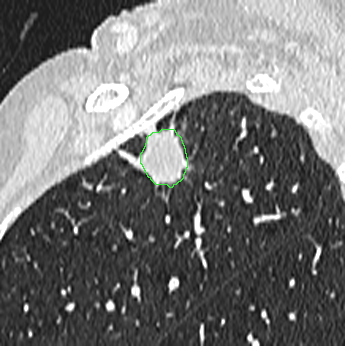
Thoracic CT, sagittal reconstruction, magnified, lung window (level -450, width 1500 HU).
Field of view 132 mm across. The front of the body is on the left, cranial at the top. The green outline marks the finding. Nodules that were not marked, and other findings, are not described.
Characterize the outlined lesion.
A solid nodule is seen in the lung; it measures about 21 by 17 mm on this plane.
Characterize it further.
It is of uniform soft-tissue density and hides the vessels within it.